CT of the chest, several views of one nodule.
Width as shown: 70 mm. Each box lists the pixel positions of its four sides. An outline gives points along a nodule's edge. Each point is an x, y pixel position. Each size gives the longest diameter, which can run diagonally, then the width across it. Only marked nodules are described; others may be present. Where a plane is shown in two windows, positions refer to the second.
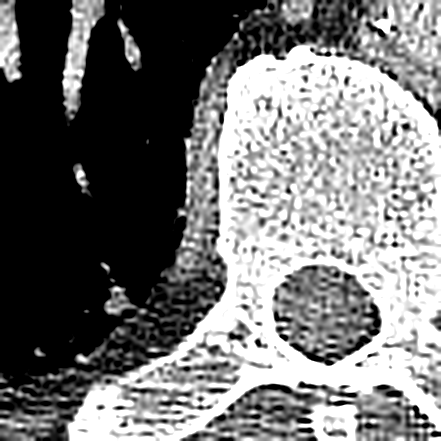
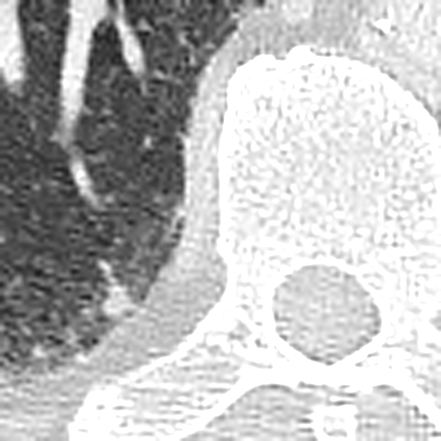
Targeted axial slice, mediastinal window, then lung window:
This slice shows a nodule of about 6 x 4 mm in the lung. Outline: (131, 293) (121, 287) (107, 292) (102, 315) (121, 316) (134, 303).
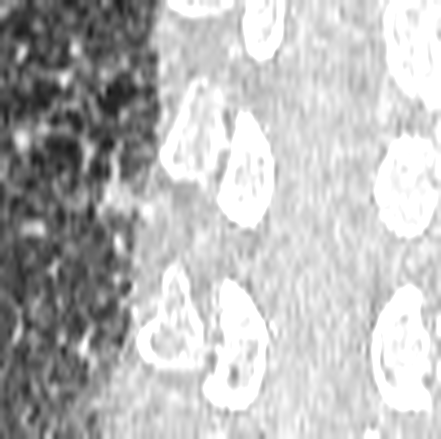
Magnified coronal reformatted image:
This plane shows a nodule of about 3 mm in the lung. It lies within left=89, top=196, right=104, bottom=210.
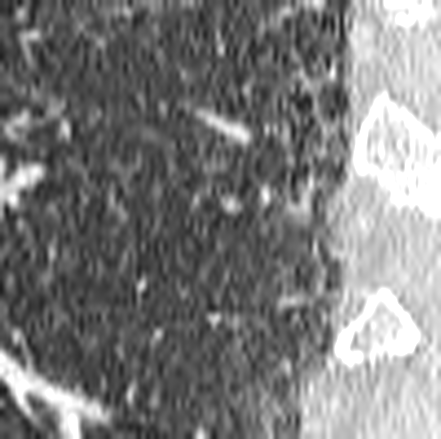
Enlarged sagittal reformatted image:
There is a nodule in the lung, measuring about 4 mm. Position: left=292, top=190, right=310, bottom=210.
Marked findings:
Nodule in the lung. It has a volume of about 45 mm³ and a craniocaudal extent of 4 mm.